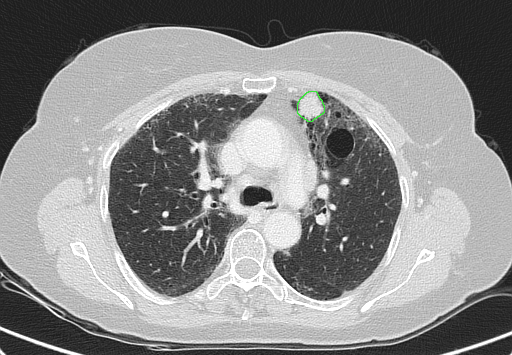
CT of the lungs, contrast-enhanced, transverse slice, lung window.
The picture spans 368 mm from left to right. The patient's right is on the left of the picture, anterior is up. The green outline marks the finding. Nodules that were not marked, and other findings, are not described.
Solid nodule in the left lung, anteriorly, about 21 x 19 mm.